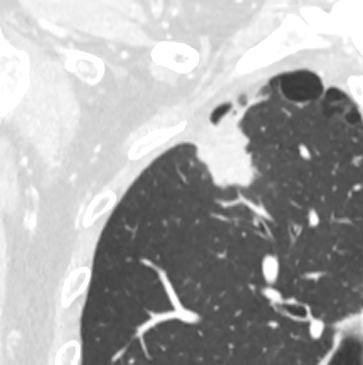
CT of the lungs, coronal reformatted image, magnified, lung window.
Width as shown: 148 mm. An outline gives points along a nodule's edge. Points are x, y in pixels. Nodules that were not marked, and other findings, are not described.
Description: Solid mass in the lung, about 33 x 24 mm. It is dense throughout, with no ground-glass part. Its edge follows 207,119 201,136 192,140 220,188 235,184 248,188 254,167 244,152 248,139 239,127 243,114 226,113 219,122.
Summary: 33 mm solid mass in the lung.